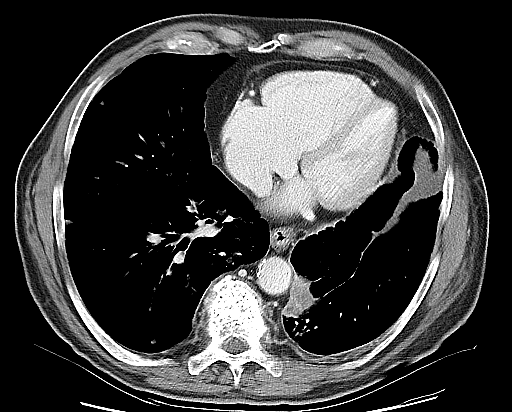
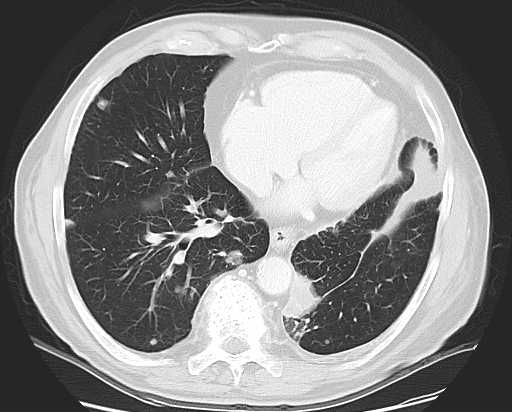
CT of the chest with intravenous contrast, axial image, mediastinal window, then lung window.
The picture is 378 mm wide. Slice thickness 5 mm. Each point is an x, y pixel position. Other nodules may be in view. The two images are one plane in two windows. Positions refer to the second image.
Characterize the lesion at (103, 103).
Nodule in the right lower lung, anterior, about 7 mm.
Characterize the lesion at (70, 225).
Oval nodule in the right lower lung, in contact with the chest wall pleura, about 10 by 8 mm.
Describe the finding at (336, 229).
Nodule in the left lung, about 10 by 6 mm.